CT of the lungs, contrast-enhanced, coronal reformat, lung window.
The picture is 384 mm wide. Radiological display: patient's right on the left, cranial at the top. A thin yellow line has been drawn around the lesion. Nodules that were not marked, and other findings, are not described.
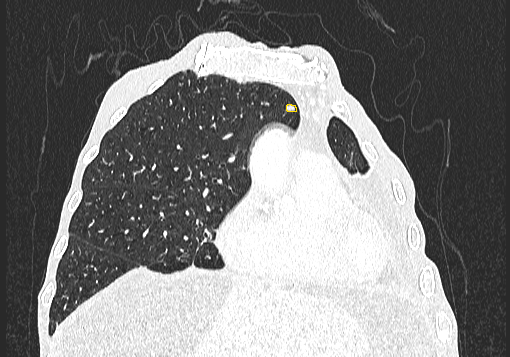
{"findings": "This plane shows a solid pulmonary nodule of about 7 x 5 mm."}